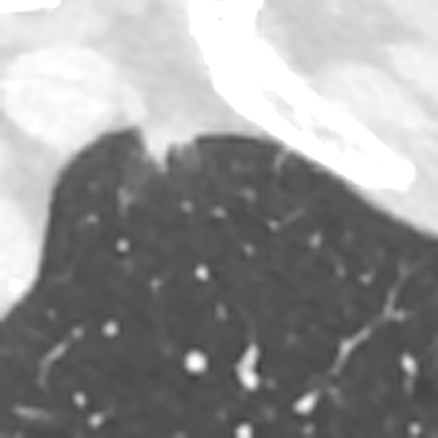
CT of the lungs, series of five magnified axial images, cranial to caudal, lung window.
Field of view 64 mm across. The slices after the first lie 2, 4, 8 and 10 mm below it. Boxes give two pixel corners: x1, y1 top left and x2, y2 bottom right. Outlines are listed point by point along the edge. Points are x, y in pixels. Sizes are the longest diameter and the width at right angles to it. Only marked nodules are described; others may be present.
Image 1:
This slice shows an irregular nodule or cluster of touching nodules of about 8 x 6 mm in the lung. It is larger on the slices below. It lies within x1=143 y1=128 x2=199 y2=169.
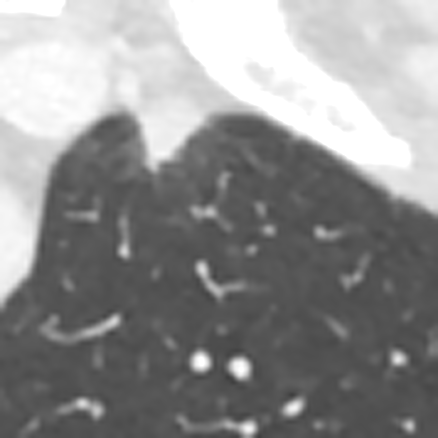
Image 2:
An irregular nodule or cluster of touching nodules is seen in the lung; it measures about 12 x 8 mm on this slice. Its edge follows 148,169 155,174 160,162 174,161 210,115 140,114 153,149.
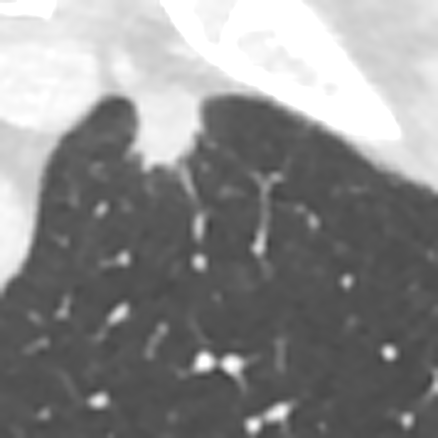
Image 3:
Solid nodule in the lung, against the costal pleura, about 13 x 12 mm. Outline: 145,89 133,97 143,113 133,148 147,159 149,174 159,167 174,171 205,135 196,114 200,100 184,89.
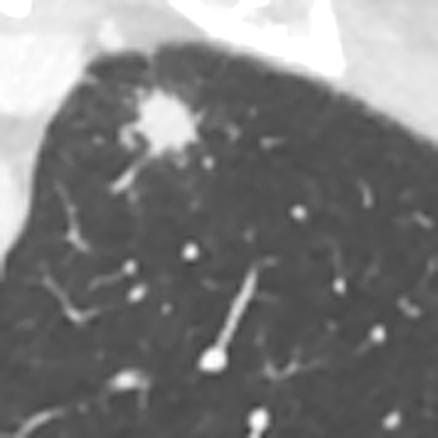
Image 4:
Cluster of touching nodules or irregular nodule in the lung, about 13 x 10 mm. Its outline runs through 120,129 125,146 135,146 141,134 152,140 155,156 194,146 205,115 175,95 150,89 138,106 142,120.
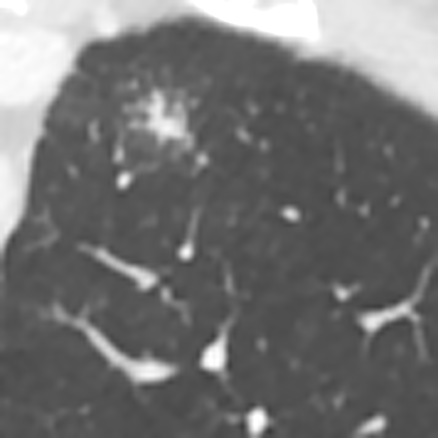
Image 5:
A solid nodule is seen in the lung; it measures about 7 x 4 mm on this slice. This slice passes near its lower edge. Its edge follows 150,123 164,146 190,145 191,136 175,119.
IMPRESSION: Solid nodule in the lung. It has a volume of about 730 mm³ and a craniocaudal extent of 11 mm.